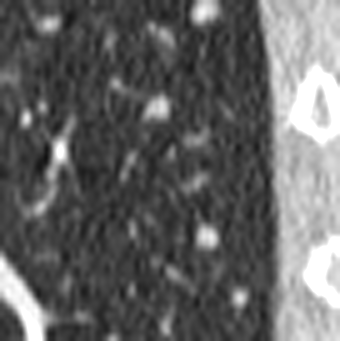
Thoracic CT, magnified sagittal reformat, lung window.
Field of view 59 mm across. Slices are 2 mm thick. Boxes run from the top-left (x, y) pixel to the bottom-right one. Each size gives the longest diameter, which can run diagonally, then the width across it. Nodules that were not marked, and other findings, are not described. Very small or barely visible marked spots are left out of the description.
FINDINGS: At least two nodules are seen on this plane. (1) 6 mm nodule, within (144, 98) to (174, 120). (2) 5 mm nodule, within (196, 225) to (220, 248).
Impression: Multiple pulmonary nodules, up to 6 mm here.